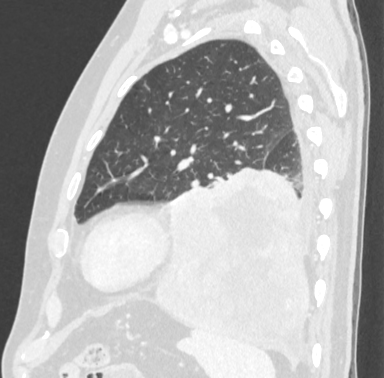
Chest CT with intravenous contrast, sagittal reformat, lung window.
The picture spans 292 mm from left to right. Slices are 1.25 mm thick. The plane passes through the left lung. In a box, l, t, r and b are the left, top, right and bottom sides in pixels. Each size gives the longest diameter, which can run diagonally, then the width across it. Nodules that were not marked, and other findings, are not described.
Findings: A solid mass is seen in the left lung; it measures about 139 by 135 mm on this plane. It is dense throughout, with no ground-glass part. It lies within l=155, t=169, r=315, b=343.
Conclusion: Solid mass in the left lung, 139 mm.